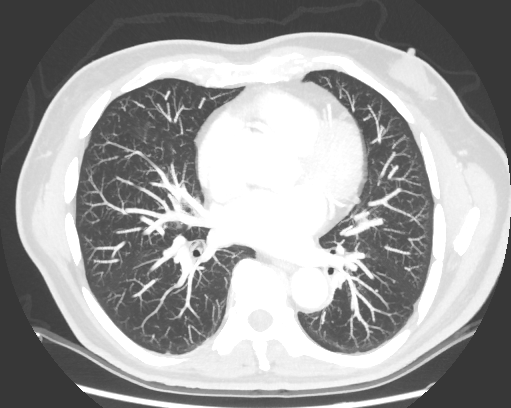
Chest CT, axial MIP over 11 mm, lung window (level -600, width 1500 HU).
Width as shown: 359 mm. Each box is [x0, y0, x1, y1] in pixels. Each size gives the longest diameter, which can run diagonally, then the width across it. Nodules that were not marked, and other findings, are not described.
{"findings": "A nodule is seen in the left lung; it measures about 6 mm on this projection.", "position": "It lies within [353, 197, 361, 205].", "impression": "Nodule in the left lung, 6 mm."}